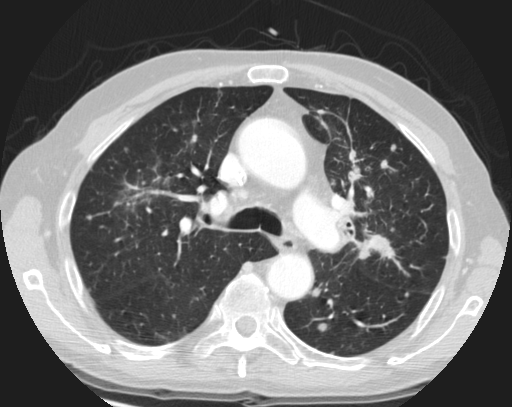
Thoracic CT with intravenous contrast, axial image, lung window.
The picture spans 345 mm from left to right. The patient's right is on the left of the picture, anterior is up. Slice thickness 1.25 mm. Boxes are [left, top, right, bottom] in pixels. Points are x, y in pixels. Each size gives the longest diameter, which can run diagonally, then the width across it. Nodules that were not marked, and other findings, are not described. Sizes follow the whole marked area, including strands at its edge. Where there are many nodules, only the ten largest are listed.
{"findings": "This slice shows many nodules. (1) Nodule, 5 mm, in the right lung, close to the pleura, within [86, 214, 92, 221]. (2) 4 mm nodule in the right lung, anteriorly, subpleural, at (126, 149). (3) Nodule, 6 x 4 mm, in the right lung, anteriorly, away from the chest wall, within [192, 135, 198, 143]. (4) 8 x 5 mm nodule in the left lung, posteriorly, within [312, 288, 321, 298]. (5) 7 mm nodule in the left lung, posteriorly, within [317, 323, 326, 332]. (6) Irregular nodule or cluster of touching nodules, 23 x 11 mm, in the left upper lung, anteriorly, within [348, 151, 363, 184]. (7) 10 x 6 mm nodule in the left lung, surrounded by aerated lung, within [364, 186, 374, 198]. (8) 26 x 20 mm solid nodule in the left lung, within [359, 234, 396, 260]. (9) 7 mm nodule in the left lung, away from the chest wall, within [381, 159, 389, 169]. (10) Nodule, 6 x 4 mm, in the left lung, anterior, subpleural, at (394, 147).", "impression": "Multiple pulmonary nodules in both lungs, up to 26 mm here."}